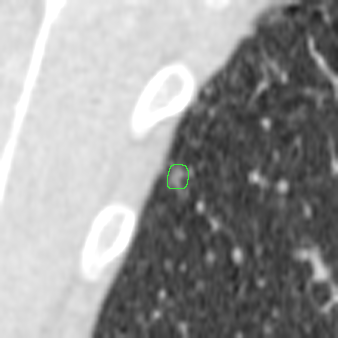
CT of the lungs, coronal reformat, magnified, lung window.
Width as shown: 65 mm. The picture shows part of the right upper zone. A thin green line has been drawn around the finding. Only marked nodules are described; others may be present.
A lung nodule is seen in the right upper zone; it measures about 5 mm on this plane.